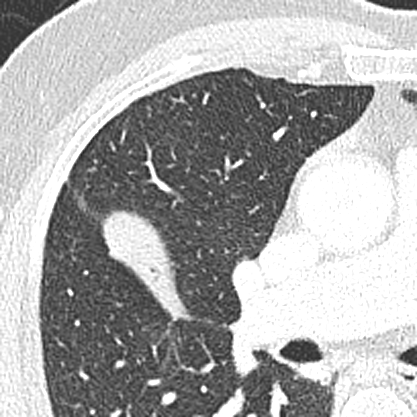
Chest CT, series of seven enlarged axial images, cranial to caudal, lung window settings.
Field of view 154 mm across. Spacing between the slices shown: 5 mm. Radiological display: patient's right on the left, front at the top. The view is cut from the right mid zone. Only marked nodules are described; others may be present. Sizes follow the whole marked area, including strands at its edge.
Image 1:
There is a solid mass in the mid zone of the right lung, measuring about 4.5 x 1.8 cm.
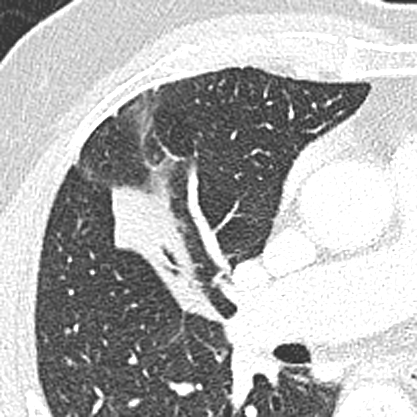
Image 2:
The mass measures about 6.6 x 2.7 cm here.
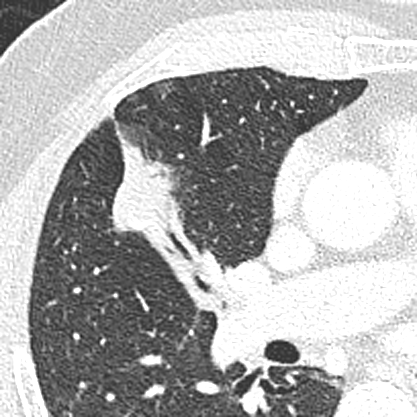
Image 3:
It measures about 7.1 x 2.5 cm on this slice.
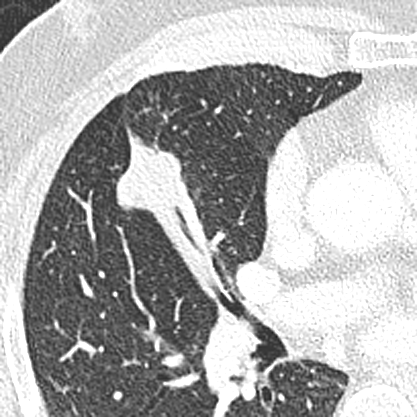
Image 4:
The mass measures about 6.6 x 2.6 cm here.
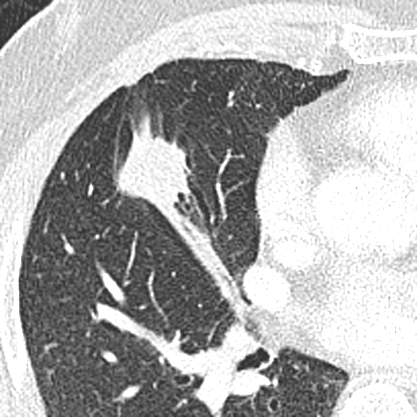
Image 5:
The mass measures about 6.1 x 2.7 cm here.
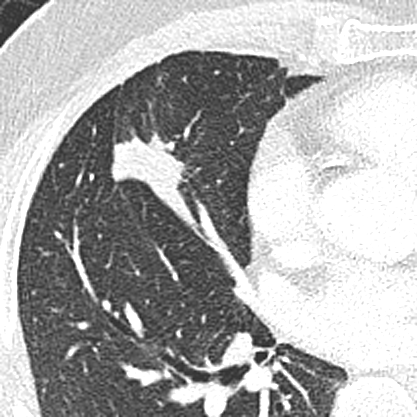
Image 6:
The mass measures about 4.0 x 2.5 cm here.
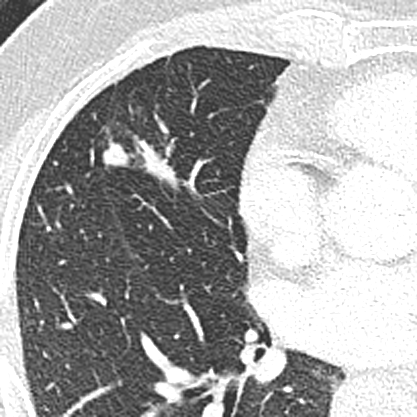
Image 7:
About 2.3 x 0.9 cm here. It is larger on the slices above.
IMPRESSION: Solid mass in the right mid zone, up to 7.1 cm on these images.